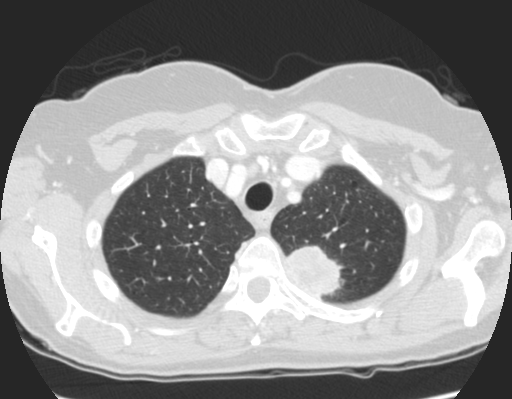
CT of the lungs, axial image, lung window settings.
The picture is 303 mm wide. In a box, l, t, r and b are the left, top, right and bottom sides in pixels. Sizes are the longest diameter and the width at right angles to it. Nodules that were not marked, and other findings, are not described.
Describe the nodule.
A solid mass is seen in the upper zone of the left lung, posterior; it measures about 38 by 28 mm on this slice.
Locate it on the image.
It lies within l=286, t=246, r=344, b=298.